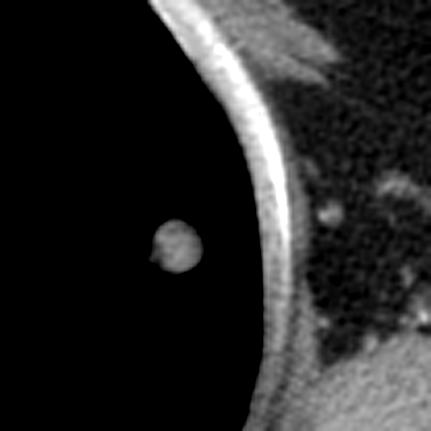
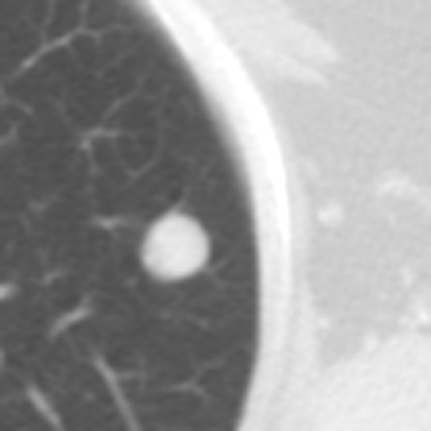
Chest CT, magnified axial slice, mediastinal window, then lung window.
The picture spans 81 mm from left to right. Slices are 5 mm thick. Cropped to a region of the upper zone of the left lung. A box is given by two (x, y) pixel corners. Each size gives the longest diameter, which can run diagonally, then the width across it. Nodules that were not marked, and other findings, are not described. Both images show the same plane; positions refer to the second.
There is a rounded solid nodule in the left upper lung, peripheral, measuring about 15 x 13 mm. It lies about 7 mm from the chest wall pleura. Its bounding box is (141, 211)-(215, 281).